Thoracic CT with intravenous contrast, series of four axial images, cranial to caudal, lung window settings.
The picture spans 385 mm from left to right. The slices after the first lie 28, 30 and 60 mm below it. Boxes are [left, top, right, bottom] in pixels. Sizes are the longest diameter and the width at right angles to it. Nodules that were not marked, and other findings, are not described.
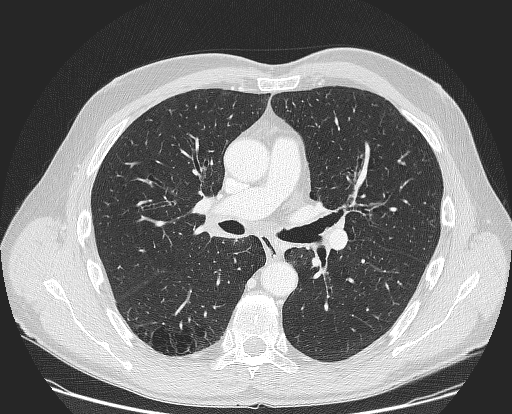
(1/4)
No nodule is marked on this slice.
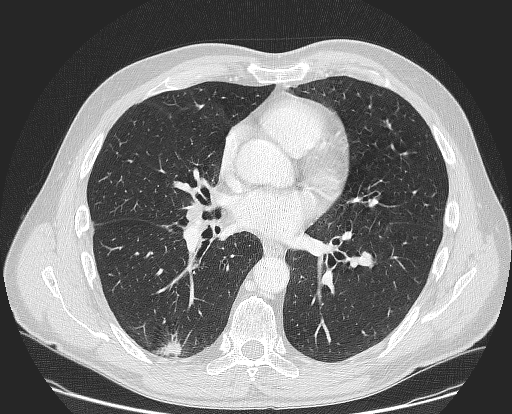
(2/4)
This slice shows a lobulated or irregular solid nodule of about 17 by 12 mm in the right lung, posteriorly, in contact with the chest wall pleura. It is dense throughout, with no ground-glass part. It lies within [159, 341, 181, 355].
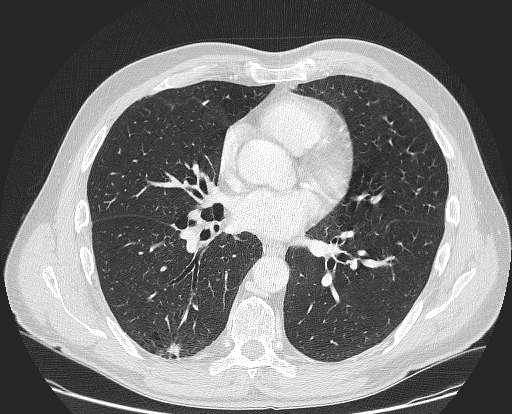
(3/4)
It measures about 10 by 9 mm on this slice. It lies within [167, 344, 179, 356].
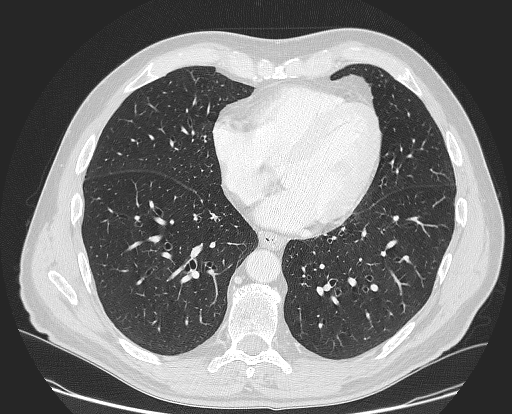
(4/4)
No nodule is recorded at this level.
Summary: Solid nodule in the right lung, up to 17 mm on these images.